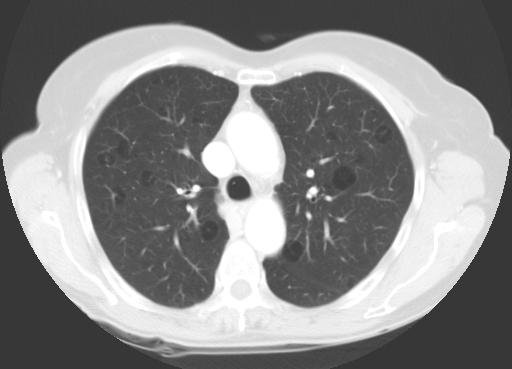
CT of the lungs, series of four axial images, cranial to caudal, lung window (level -600, width 1500 HU).
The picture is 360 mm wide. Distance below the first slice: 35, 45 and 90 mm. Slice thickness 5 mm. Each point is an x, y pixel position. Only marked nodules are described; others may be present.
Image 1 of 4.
No marked nodule on this slice.
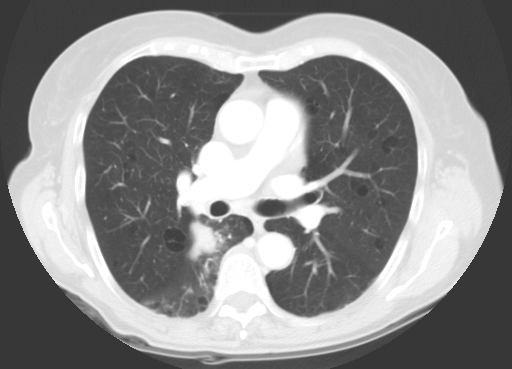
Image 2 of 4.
There is a solid mass in the right mid lung, measuring about 31 by 28 mm. Position: (205, 241).
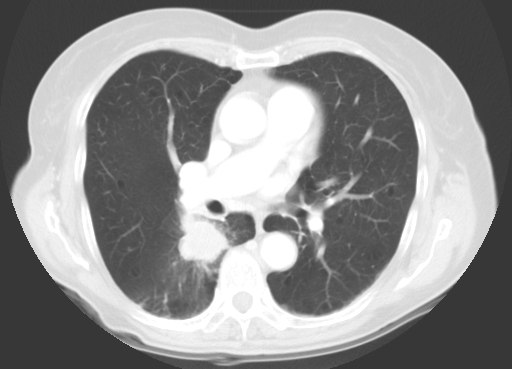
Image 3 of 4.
At this level it is about 48 by 33 mm. It is dense throughout, with no ground-glass part. It lies at (200, 241).
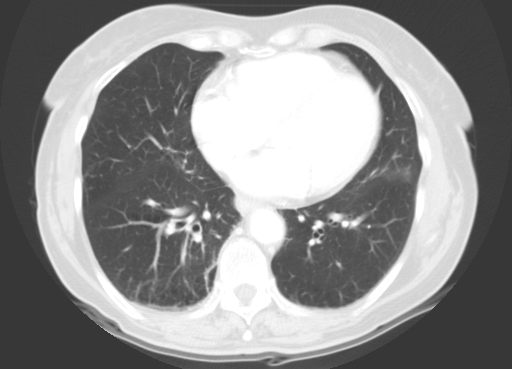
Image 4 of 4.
No nodule is recorded at this level.
Summary: Solid mass in the right mid lung, up to 48 mm on these images.